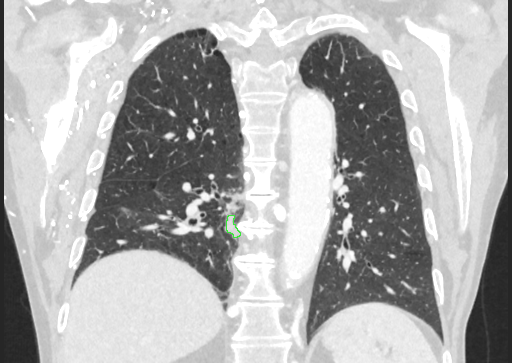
Chest CT, contrast-enhanced, coronal reformatted image, lung window settings.
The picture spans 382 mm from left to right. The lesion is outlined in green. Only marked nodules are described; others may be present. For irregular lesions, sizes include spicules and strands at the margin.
An irregular solid nodule is seen in the right lung; it measures about 16 x 8 mm on this plane. It is of uniform soft-tissue density and hides the vessels within it.